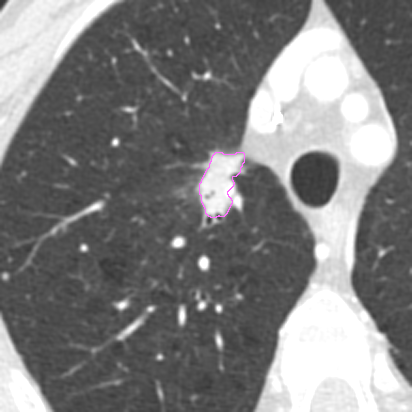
Thoracic CT, axial slice, magnified, lung window.
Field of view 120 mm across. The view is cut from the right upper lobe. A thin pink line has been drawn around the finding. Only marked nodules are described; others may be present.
FINDINGS: Solid nodule in the right upper lobe, about 2.0 x 1.1 cm. It is of uniform soft-tissue density and hides the vessels within it.